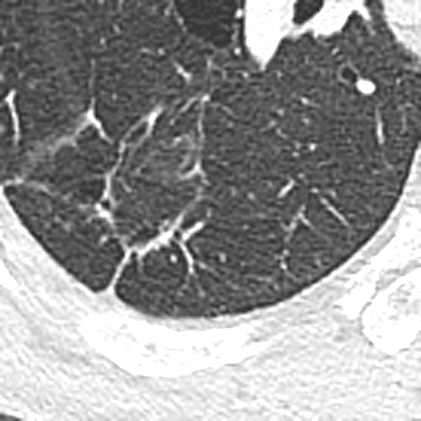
Thoracic CT, three enlarged axial slices from top to bottom, lung window settings.
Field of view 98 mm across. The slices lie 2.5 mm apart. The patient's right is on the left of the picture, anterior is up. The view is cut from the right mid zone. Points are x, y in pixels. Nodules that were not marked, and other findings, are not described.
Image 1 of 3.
This slice shows a solid nodule of about 8 by 3 mm in the mid zone of the right lung. Position: (163, 243).
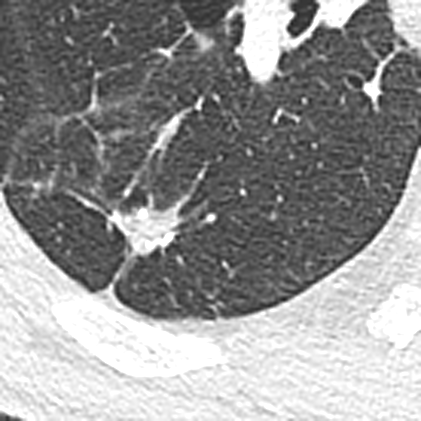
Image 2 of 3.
The nodule measures about 17 by 12 mm here. It is of uniform soft-tissue density and hides the vessels within it.
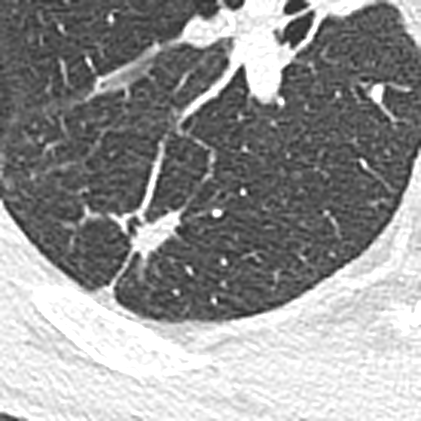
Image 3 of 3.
The nodule measures about 15 by 8 mm here.
IMPRESSION: Solid nodule in the mid zone of the right lung, up to 17 mm on these images.